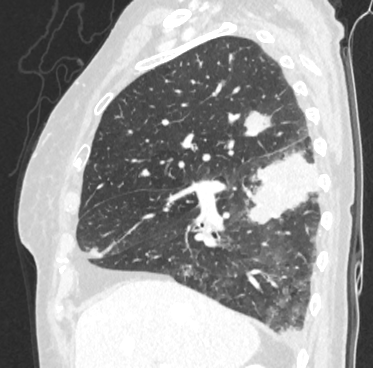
Thoracic CT, contrast-enhanced, sagittal reconstruction, lung window settings.
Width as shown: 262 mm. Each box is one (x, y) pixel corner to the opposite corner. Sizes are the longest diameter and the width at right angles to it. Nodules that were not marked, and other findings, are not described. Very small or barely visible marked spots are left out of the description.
- Findings: There is a solid nodule in the lung, posteriorly, measuring about 1.8 x 1.6 cm.
- Appearance: It is of uniform soft-tissue density and hides the vessels within it.
- Position: Its bounding box is (245, 112) to (270, 131).